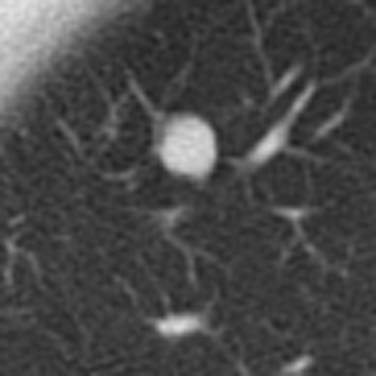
Chest CT, magnified axial slice, lung window.
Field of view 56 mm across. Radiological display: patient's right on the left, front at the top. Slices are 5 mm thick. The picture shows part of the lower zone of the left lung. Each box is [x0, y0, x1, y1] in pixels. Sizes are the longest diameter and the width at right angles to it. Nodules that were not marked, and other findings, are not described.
Description: A nodule is seen in the left lower lung, away from the chest wall; it measures about 11 x 9 mm on this slice. It lies within [157, 112, 214, 181].
Summary: Nodule in the left lower lung, 11 mm.